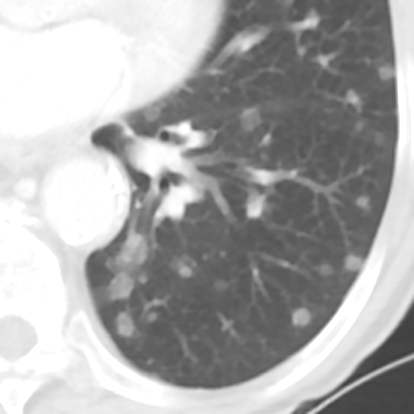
CT of the lungs, enlarged transverse slice, lung window.
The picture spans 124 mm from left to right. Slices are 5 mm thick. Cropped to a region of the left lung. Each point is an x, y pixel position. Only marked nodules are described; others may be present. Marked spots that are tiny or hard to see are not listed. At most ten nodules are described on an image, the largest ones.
FINDINGS: This slice shows at least 12 nodules. (1) Lung nodule, 22 by 11 mm, in the left lung, at (136, 252). (2) 9 by 7 mm lung nodule in the left lung, close to the pleura, at (128, 328). (3) 4 mm lung nodule in the left lung, away from the chest wall, at (144, 279). (4) Lung nodule, 5 mm, in the left lung, at (185, 270). (5) 9 by 5 mm lung nodule in the left lung, surrounded by aerated lung, at (254, 207). (6) 7 mm lung nodule in the left lung, close to the pleura, at (300, 319). (7) Lung nodule, 5 by 3 mm, in the left lung, subpleural, at (325, 271). (8) 5 mm lung nodule in the left lung, at (354, 262). (9) 4 mm lung nodule in the left lung, at (354, 100). (10) 6 mm lung nodule in the left lung, in contact with the chest wall pleura, at (385, 73).
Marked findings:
Multiple pulmonary nodules, up to 22 mm here.